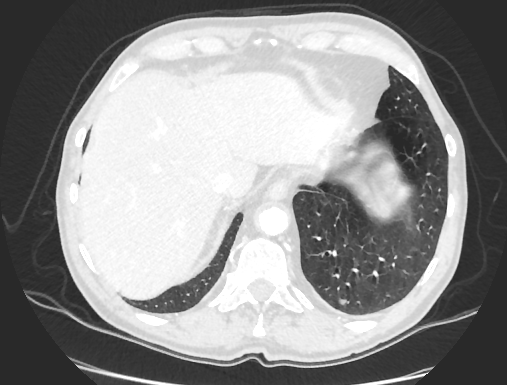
Chest CT, transverse slice, lung window.
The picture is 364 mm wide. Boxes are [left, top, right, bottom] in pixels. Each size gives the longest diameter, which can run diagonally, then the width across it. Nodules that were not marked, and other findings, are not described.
{"findings": "This slice shows a solid nodule of about 5 mm in the left lower lobe, posteriorly.", "position": "It lies within [340, 300, 346, 304]."}